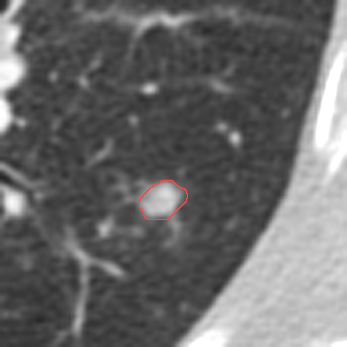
CT of the lungs, enlarged transverse slice, lung window settings.
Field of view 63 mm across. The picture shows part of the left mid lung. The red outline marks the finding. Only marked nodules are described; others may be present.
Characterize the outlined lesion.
There is a solid nodule in the left mid zone, measuring about 8 x 6 mm.
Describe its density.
It is of uniform soft-tissue density and hides the vessels within it.